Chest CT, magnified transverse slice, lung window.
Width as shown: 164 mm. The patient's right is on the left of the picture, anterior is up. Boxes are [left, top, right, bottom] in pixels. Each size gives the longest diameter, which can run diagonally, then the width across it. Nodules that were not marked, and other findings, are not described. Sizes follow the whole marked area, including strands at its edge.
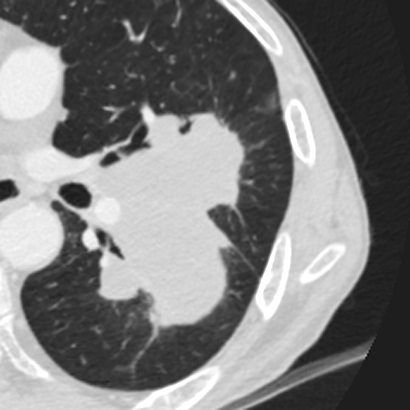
Findings: This slice shows a lobulated or irregular solid mass of about 90 by 68 mm in the lung. Position: [80, 114, 244, 332].